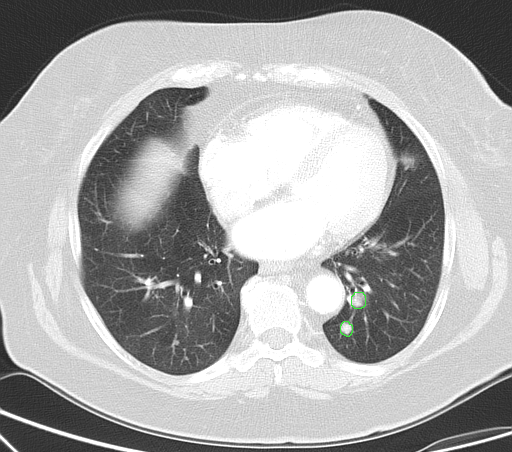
Thoracic CT, axial slice, lung window (level -550, width 1400 HU).
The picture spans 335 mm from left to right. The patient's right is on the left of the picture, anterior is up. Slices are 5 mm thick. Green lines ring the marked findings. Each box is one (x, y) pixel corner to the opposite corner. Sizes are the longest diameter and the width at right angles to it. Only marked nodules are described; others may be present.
On this image: There are two pulmonary nodules on this slice. (1) Nodule, 0.9 x 0.8 cm, in the left lower zone, posteriorly, within (341, 322) to (351, 335). (2) 1.1 x 0.9 cm solid nodule in the left lower lobe, posteriorly, within (352, 293) to (364, 307).
Impression: Two pulmonary nodules in the left lung, the largest 1.1 cm on this slice.